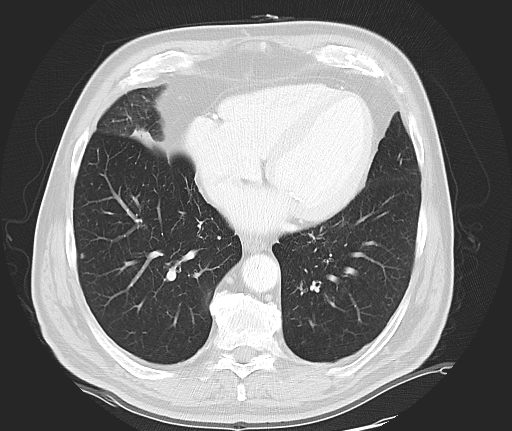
CT of the chest, an overview slice, then enlarged views.
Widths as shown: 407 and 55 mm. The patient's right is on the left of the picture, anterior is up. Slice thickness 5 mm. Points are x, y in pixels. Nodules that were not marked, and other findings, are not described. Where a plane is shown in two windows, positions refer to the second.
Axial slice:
This slice shows a nodule of about 5 mm in the right lower lobe, peripheral. Location on the image: (83, 256).
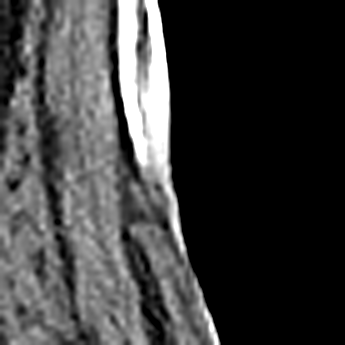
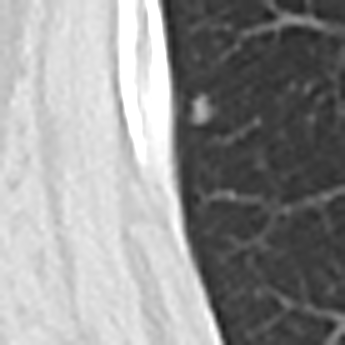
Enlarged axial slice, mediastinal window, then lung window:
Nodule in the lung, peripheral, about 5 mm. It lies at (205, 112).
Impression: Nodule in the right lower lobe, up to 5 mm on these images.